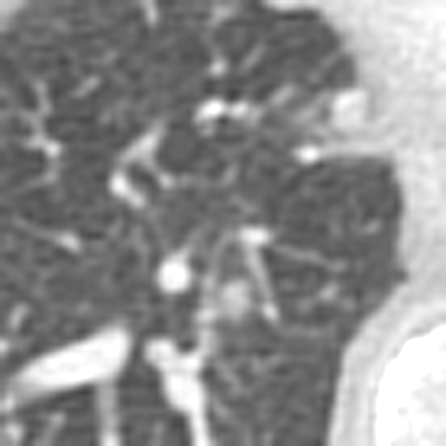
Thoracic CT, transverse slice, magnified, lung window settings.
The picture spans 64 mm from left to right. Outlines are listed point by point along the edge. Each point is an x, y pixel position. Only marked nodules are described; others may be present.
This slice shows two pulmonary nodules. (1) Solid nodule, 6 mm, outline (241, 280) (228, 292) (226, 310) (233, 320) (247, 322) (258, 299). (2) 6 mm nodule, outline (357, 91) (337, 106) (340, 128) (367, 125) (367, 107).